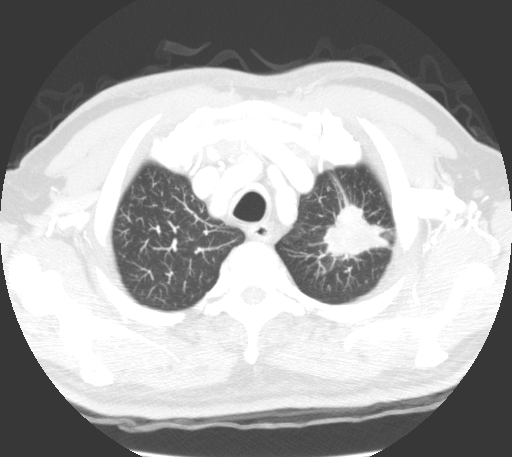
CT of the lungs, axial maximum intensity projection, 8 mm slab, lung window (level -600, width 1500 HU).
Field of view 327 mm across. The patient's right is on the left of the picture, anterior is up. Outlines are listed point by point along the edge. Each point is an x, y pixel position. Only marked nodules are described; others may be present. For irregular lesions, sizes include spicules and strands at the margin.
Irregular solid mass in the left upper lobe, about 47 by 40 mm. Outline: 324,237 324,255 342,255 350,259 374,247 391,249 381,235 392,228 370,223 362,214 363,209 345,201 337,221 327,229.